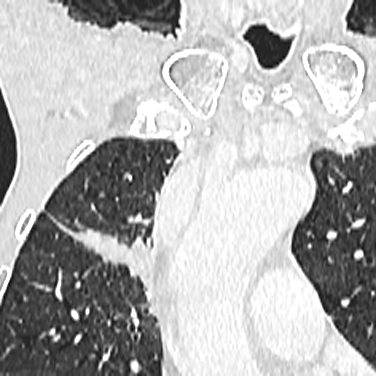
CT of the chest, targeted coronal reformat, lung window (level -500, width 1500 HU).
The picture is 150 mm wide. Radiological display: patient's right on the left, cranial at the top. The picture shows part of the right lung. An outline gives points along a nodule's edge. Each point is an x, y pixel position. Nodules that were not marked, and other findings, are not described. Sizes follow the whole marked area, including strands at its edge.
Description: A solid mass is seen in the right lung; it measures about 43 x 15 mm on this plane. Its edge follows (58, 224) (66, 234) (91, 247) (103, 259) (125, 262) (141, 278) (151, 278) (156, 256) (152, 244) (146, 246) (141, 241) (118, 244) (111, 235) (93, 232) (89, 226) (76, 229).